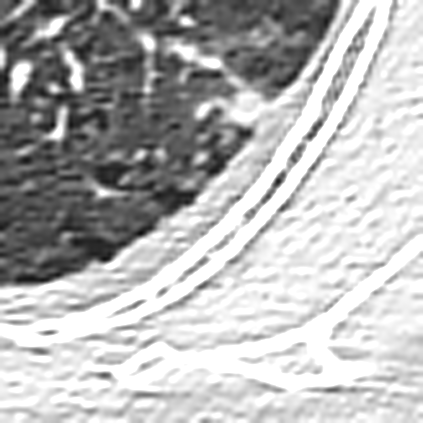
Chest CT, targeted axial slice, lung window.
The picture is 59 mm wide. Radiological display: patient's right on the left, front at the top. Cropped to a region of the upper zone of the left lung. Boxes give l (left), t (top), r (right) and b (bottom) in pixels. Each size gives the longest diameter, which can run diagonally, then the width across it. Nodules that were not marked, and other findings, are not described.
Description: There is a nodule in the left upper lung, against the costal pleura, measuring about 7 x 5 mm. Position: l=232, t=88, r=272, b=128.